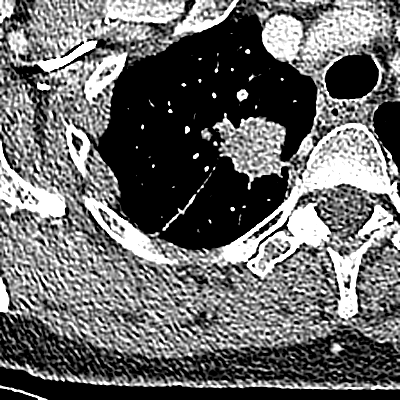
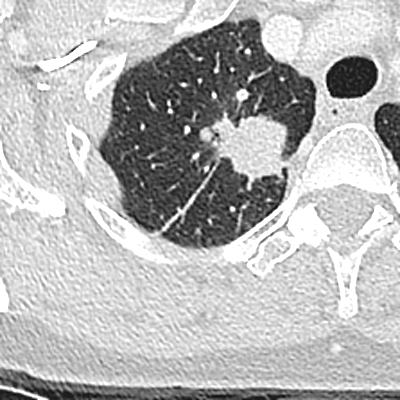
Thoracic CT, magnified axial image, shown in a soft-tissue window and a lung window.
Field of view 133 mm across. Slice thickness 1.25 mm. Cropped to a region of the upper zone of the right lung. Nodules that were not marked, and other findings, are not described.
Solid nodule in the right upper zone, about 2.9 x 2.2 cm. On the soft-tissue window it remains visible, about 110 HU.